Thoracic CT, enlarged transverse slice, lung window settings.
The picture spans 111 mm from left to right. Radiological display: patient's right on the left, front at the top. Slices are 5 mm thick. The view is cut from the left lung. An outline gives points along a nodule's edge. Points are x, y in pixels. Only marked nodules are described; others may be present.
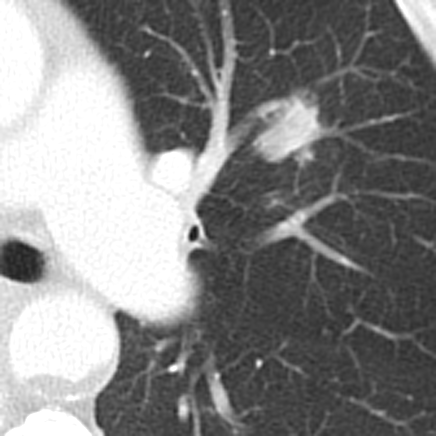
Findings: There is a solid nodule in the left lung, surrounded by aerated lung, measuring about 2.0 x 1.5 cm. It is of uniform soft-tissue density and hides the vessels within it. Its outline runs through 313,94 294,99 257,136 257,149 265,157 292,155 297,162 313,159 313,149 321,138 320,104.
Conclusion: 2.0 cm solid nodule in the left lung.